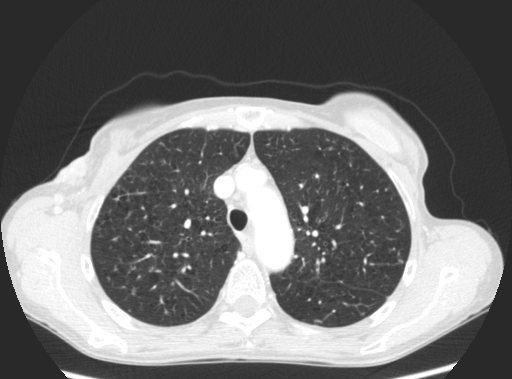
CT of the chest, axial slice through the upper lungs, lung window settings.
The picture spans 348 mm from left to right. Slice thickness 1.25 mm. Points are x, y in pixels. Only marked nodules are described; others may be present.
On this image: Three nodules are seen on this slice. (1) Nodule, 4 mm, in the right upper zone, posterior, peripheral, at (109, 278). (2) Nodule, 7 x 4 mm, in the right upper lung, posterior, at (134, 292). (3) Nodule, 5 mm, in the left upper lung, against the costal pleura, at (401, 262).
Summary: Multiple pulmonary nodules in both lungs, up to 7 mm here.